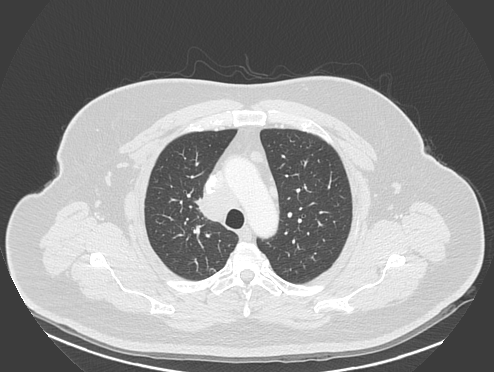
Thoracic CT, axial slice, lung window (level -600, width 1600 HU).
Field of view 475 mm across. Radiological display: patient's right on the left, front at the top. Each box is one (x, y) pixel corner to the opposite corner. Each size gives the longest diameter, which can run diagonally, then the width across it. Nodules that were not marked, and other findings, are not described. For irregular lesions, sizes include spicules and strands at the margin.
{"findings": "A solid lesion is seen in the right upper lobe, abutting the mediastinal or hilar structures; it measures about 43 by 41 mm on this slice.", "appearance": "It is dense throughout, with no ground-glass part.", "position": "(196, 180) to (240, 222).", "impression": "Solid lesion in the right upper lobe, 43 mm."}